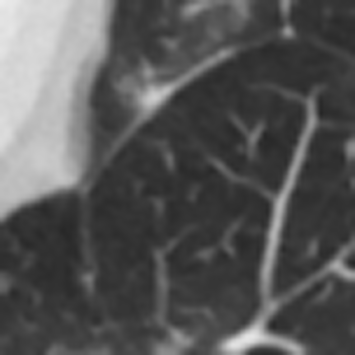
CT of the chest, targeted transverse slice, lung window settings.
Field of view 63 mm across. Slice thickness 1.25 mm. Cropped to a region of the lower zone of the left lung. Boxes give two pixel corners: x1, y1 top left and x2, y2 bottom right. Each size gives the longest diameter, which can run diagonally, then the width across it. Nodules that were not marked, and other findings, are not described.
On this image: Solid pulmonary nodule in the left lower zone, about 6 mm. It is larger on the slices above. It lies within x1=135 y1=84 x2=162 y2=111.